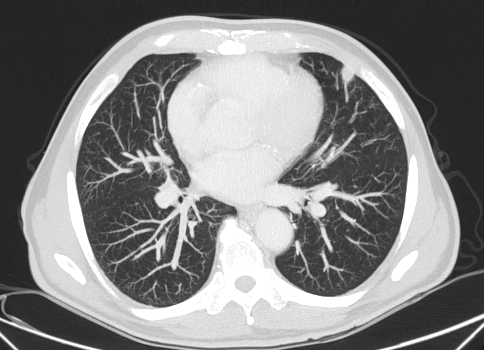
CT of the chest with intravenous contrast, axial MIP over 11 mm, lung window.
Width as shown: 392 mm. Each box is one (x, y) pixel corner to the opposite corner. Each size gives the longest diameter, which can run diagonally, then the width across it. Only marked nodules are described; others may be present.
A solid nodule is seen in the left mid zone, anteriorly; it measures about 20 by 12 mm on this projection. Position: (340, 66) to (355, 90).